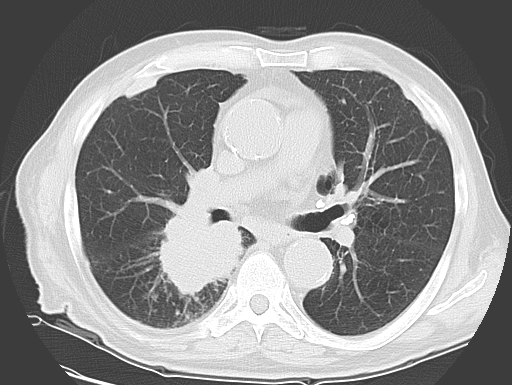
Thoracic CT, axial slice, lung window.
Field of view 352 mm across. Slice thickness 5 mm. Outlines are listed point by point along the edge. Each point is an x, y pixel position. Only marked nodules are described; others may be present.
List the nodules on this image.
There are three pulmonary lesions on this slice. (1) 0.4 x 0.4 cm lung nodule in the mid zone of the right lung, posterior, subpleural, at (178, 312). (2) Lung nodule, 0.4 x 0.4 cm, in the mid zone of the right lung, posteriorly, against the mediastinum or hilum, at (187, 315). (3) 6.1 x 5.9 cm solid lung mass in the right mid lung, abutting the mediastinal or hilar structures, outline 172,216 164,224 167,240 160,243 160,262 173,287 196,301 196,295 205,285 228,280 243,254 243,240 238,229 228,222 202,227 191,219.